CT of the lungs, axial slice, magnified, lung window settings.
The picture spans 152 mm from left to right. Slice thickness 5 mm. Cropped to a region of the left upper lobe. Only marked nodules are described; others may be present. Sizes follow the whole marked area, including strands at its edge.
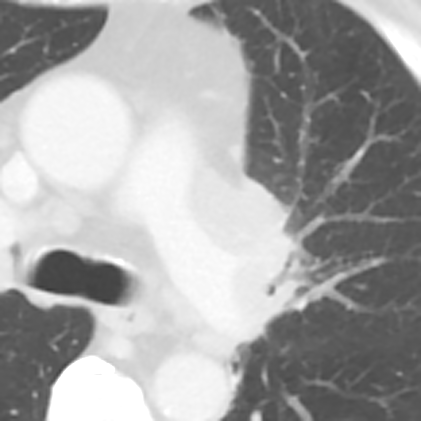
On this image: There is an irregular mass or group of merging nodules in the left upper lobe, measuring about 58 x 31 mm.